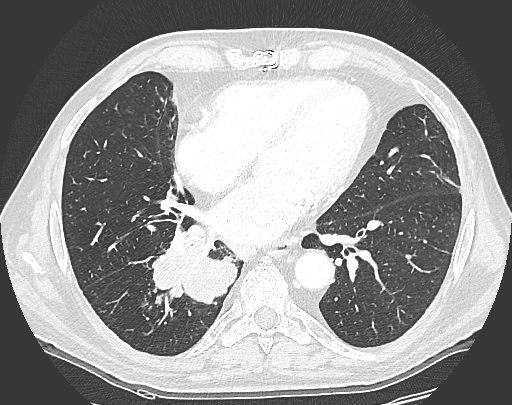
CT of the chest, transverse slice, lung window.
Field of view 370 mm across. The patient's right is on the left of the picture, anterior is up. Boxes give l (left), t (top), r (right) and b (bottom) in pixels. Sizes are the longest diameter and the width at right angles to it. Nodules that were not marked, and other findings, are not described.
On this image: There is a solid mass in the mid zone of the right lung, measuring about 62 x 46 mm. Position: l=152, t=242, r=237, b=304.